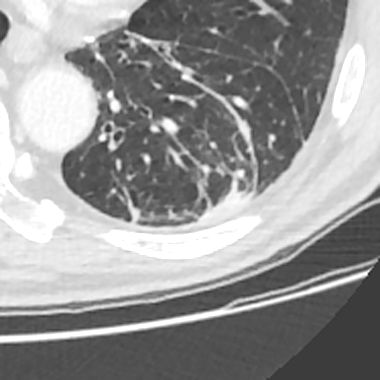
Chest CT, enlarged transverse slice, lung window (level -600, width 1600 HU).
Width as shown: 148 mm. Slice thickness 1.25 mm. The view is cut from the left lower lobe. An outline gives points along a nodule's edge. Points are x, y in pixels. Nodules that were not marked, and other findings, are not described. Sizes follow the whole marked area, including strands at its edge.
Irregular solid lesion in the left lower lobe, abutting the pleura, about 2.5 x 1.0 cm. Its edge follows 254,195 246,197 237,190 234,184 225,198 216,207 205,212 197,220 197,224 225,218 249,204.